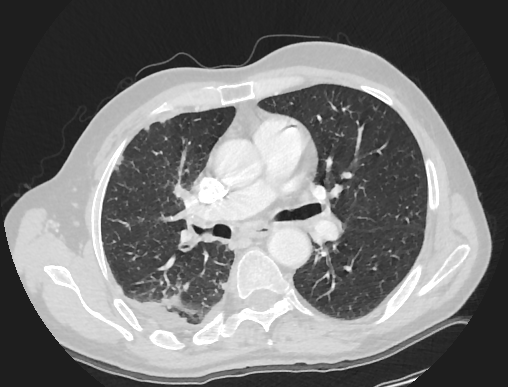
CT of the chest, axial image, lung window (level -450, width 1500 HU).
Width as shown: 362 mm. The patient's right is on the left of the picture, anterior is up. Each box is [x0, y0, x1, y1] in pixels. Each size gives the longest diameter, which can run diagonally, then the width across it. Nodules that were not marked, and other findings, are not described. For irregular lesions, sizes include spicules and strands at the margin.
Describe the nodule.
An irregular nodule or cluster of touching nodules is seen in the mid zone of the right lung, posterior; it measures about 1.9 x 1.6 cm on this slice.
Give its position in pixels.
It lies within [160, 290, 185, 311].